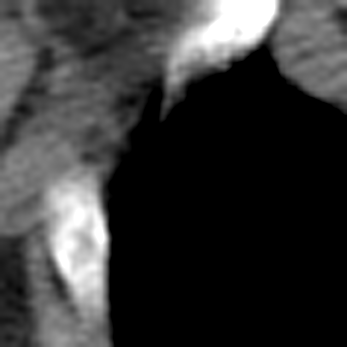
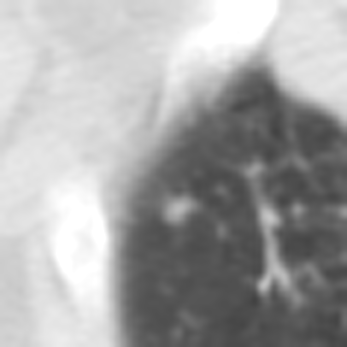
CT of the lungs, targeted axial slice, shown in a soft-tissue window and a lung window.
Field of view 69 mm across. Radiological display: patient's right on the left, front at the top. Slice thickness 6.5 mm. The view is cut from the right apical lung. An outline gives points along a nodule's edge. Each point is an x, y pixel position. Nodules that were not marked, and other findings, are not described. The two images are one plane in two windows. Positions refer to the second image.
Description: There is an oval nodule in the right apical lung, close to the pleura, measuring about 8 by 6 mm. Its edge follows 202,206 189,194 178,195 165,209 165,225 178,228 192,221.
Impression: 8 mm nodule in the right apical zone.